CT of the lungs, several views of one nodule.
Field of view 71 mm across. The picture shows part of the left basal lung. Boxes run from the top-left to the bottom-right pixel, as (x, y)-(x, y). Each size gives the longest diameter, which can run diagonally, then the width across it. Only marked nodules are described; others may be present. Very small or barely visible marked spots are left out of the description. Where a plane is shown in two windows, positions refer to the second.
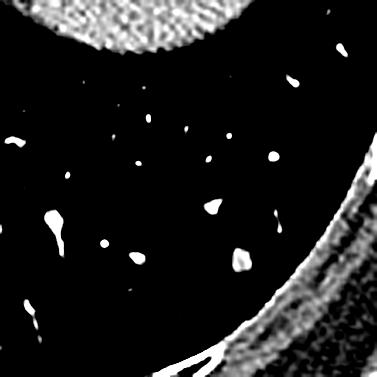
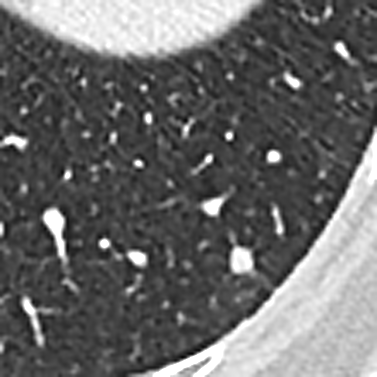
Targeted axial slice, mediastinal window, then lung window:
Solid nodule in the left basal lung, close to the pleura, about 6 mm. It lies about 5 mm from the chest wall pleura. Its bounding box is (230, 243)-(256, 273).
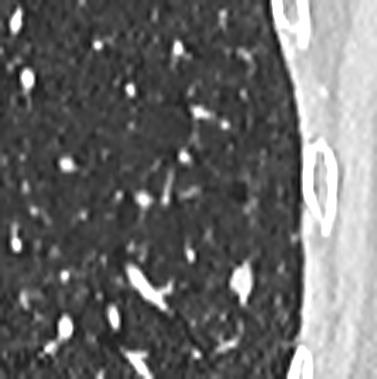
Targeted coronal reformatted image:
There is a solid nodule in the left basal zone, measuring about 6 x 4 mm. Location on the image: (231, 272)-(255, 298).
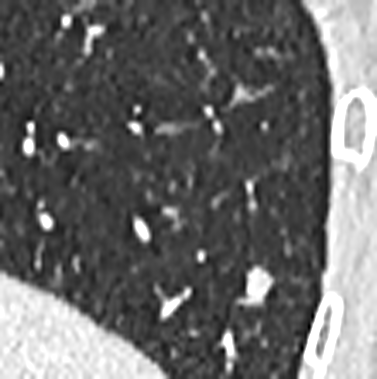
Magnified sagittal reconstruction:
Solid nodule in the basal zone of the left lung, about 6 mm. It lies within (246, 272)-(272, 298).
Summary: Solid nodule in the left basal zone, up to 6 mm on these images.